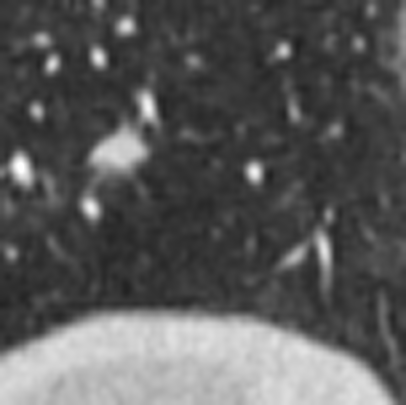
CT of the lungs, magnified coronal reformatted image, lung window.
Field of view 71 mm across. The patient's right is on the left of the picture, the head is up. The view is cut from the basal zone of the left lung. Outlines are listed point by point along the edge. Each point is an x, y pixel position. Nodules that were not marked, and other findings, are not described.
On this image: There is a solid nodule in the left basal zone, measuring about 11 by 7 mm. Outline: (144, 128) (131, 126) (104, 138) (91, 162) (142, 163) (150, 153).